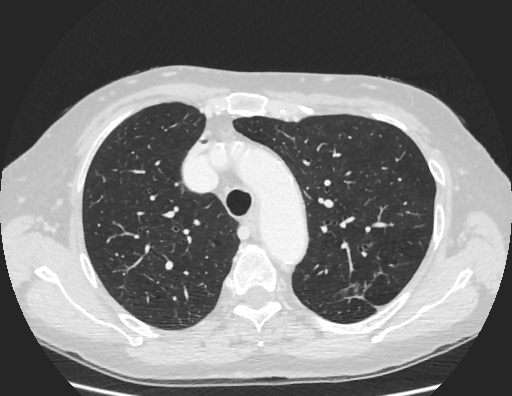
CT of the lungs, contrast-enhanced, series of five axial images, cranial to caudal, lung window.
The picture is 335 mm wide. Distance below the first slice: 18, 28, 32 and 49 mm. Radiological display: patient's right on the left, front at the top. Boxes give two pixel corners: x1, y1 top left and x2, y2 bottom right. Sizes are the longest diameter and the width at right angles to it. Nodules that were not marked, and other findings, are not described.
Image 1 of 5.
No nodule is marked on this slice.
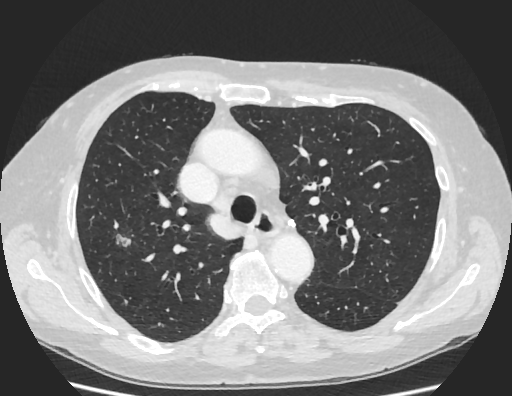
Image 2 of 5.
There is a solid nodule in the right lung, measuring about 11 x 7 mm. It lies within x1=117 y1=234 x2=131 y2=246.
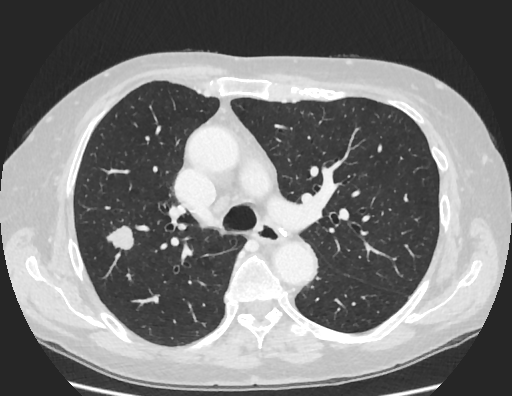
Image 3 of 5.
At this level it is about 18 x 17 mm. It is dense throughout, with no ground-glass part. Position: x1=107 y1=224 x2=134 y2=249.
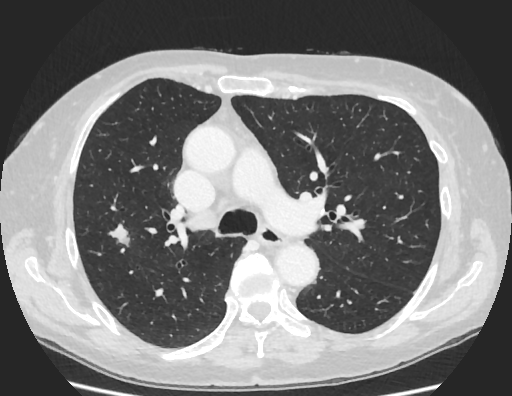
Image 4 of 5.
At this level it is about 16 x 13 mm. Its bounding box is x1=108 y1=223 x2=130 y2=246.
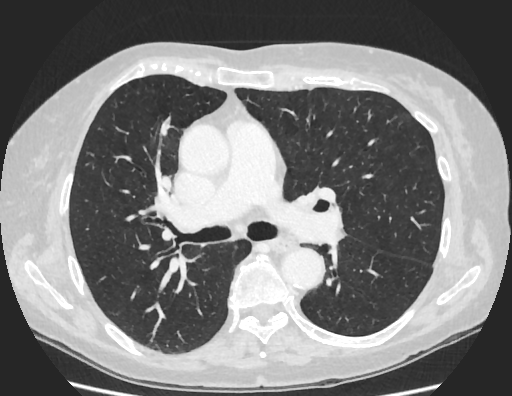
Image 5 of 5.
No nodule is marked on this slice.
IMPRESSION: Solid nodule in the right lung, up to 18 mm on these images.